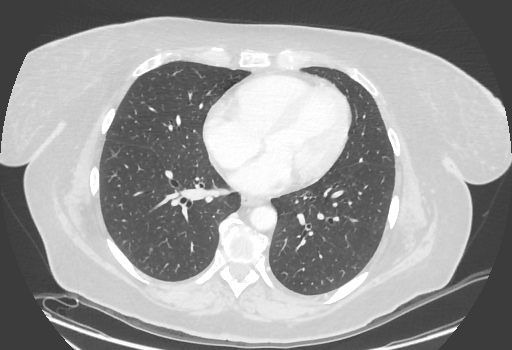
CT of the chest, contrast-enhanced, series of four axial images, cranial to caudal, lung window.
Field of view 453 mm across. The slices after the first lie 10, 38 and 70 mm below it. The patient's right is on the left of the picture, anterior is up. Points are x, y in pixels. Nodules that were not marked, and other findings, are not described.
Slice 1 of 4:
Nodule in the right lung, posteriorly, about 4 mm. This slice passes near its upper edge. Location on the image: (151, 250).
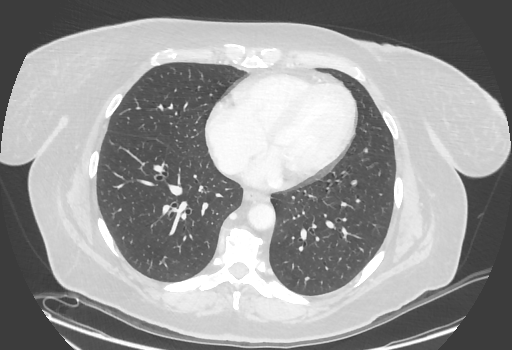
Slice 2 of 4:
There is a nodule in the left lower lobe, posteriorly, measuring about 5 mm. It lies at (307, 279).
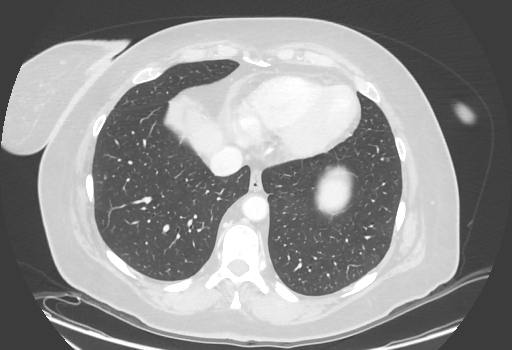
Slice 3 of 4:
There is a nodule in the lower zone of the right lung, measuring about 4 mm. Position: (106, 177).
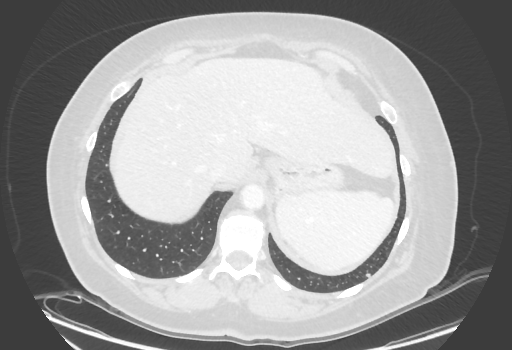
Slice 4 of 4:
A nodule is seen in the lower zone of the left lung, posteriorly, abutting the pleura; it measures about 5 mm on this slice. Location on the image: (367, 275).
IMPRESSION: These slices show multiple nodules in both lungs.